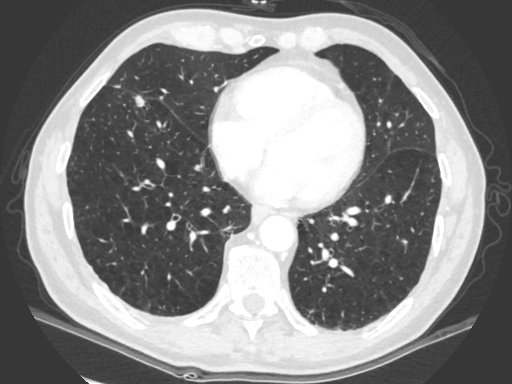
Chest CT with intravenous contrast, axial image, lung window.
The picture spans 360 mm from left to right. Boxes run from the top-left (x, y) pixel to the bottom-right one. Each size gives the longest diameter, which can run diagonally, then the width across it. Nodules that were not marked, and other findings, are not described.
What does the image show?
This slice shows a nodule of about 0.6 x 0.4 cm in the right lower lung, anterior.
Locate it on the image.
Position: (137, 97) to (143, 105).